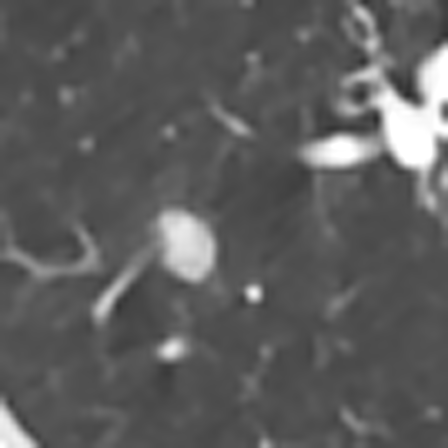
CT of the lungs, transverse slice, magnified, lung window.
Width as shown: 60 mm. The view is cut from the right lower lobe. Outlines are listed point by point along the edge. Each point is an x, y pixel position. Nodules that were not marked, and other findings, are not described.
On this image: There is a solid pulmonary nodule in the right lower lobe, surrounded by aerated lung, measuring about 9 mm. Outline: 176,215 161,231 161,263 179,280 204,279 219,244 199,216.